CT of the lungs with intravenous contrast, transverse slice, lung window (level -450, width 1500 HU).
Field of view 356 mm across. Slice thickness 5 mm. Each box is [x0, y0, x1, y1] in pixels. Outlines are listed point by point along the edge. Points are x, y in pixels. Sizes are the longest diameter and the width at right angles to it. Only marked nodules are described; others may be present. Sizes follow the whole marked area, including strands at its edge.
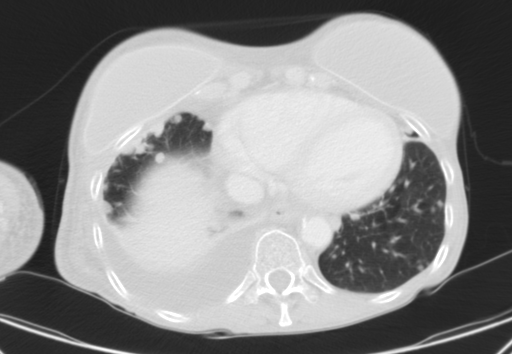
- Findings: At least nine lesions are seen on this slice. (1) Lung nodule, 10 x 6 mm, in the right basal lung, posterior, against the costal pleura, within [104, 200, 112, 214]. (2) Band-like opacity, 50 x 12 mm, in the right basal zone, anterior, outline 180,113 135,141 121,153 142,154 152,149 154,145 146,141 151,133 159,137 164,129 164,125 168,121 175,124 178,123. (3) 8 x 6 mm lung nodule in the right basal zone, within [155, 152, 163, 162]. (4) Lung nodule, 7 mm, in the basal zone of the right lung, anterior, within [202, 122, 211, 131]. (5) Lung nodule, 4 mm, in the lower zone of the left lung, posterior, at (334, 257). (6) Lung nodule, 4 mm, in the left lower zone, posteriorly, within [417, 265, 423, 270]. (7) 3 mm lung nodule in the left lower zone, posteriorly, against the costal pleura, at (428, 263). (8) 4 mm lung nodule in the left lower zone, at (433, 209). (9) Lung nodule, 6 x 4 mm, in the left lower zone, in contact with the chest wall pleura, within [438, 200, 444, 208].